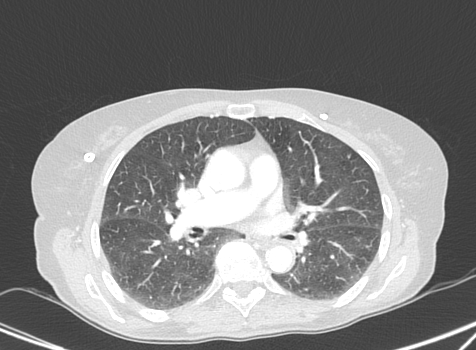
Chest CT, axial image, lung window.
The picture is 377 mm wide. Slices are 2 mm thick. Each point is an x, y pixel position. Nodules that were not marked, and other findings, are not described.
Description: Nodule in the left mid lung, anteriorly, subpleural, about 0.3 x 0.3 cm. It lies about 4 mm from the chest wall pleura. Position: (349, 157).
Impression: Nodule in the mid zone of the left lung, 0.3 cm in average diameter.